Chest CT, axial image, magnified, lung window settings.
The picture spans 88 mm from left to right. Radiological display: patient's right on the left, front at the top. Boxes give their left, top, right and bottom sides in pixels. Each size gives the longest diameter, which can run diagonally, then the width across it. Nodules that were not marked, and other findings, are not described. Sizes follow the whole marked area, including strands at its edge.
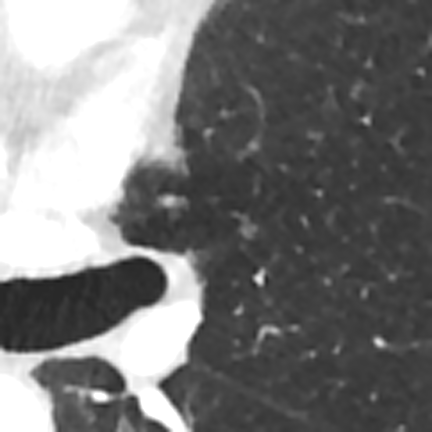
Findings: This slice shows at least two nodules. (1) Cluster of touching nodules or irregular nodule, 16 by 8 mm, within left=150, top=98, right=188, bottom=174. (2) 3 mm nodule, within left=162, top=196, right=177, bottom=208.
Summary: Multiple pulmonary nodules, up to 16 mm here.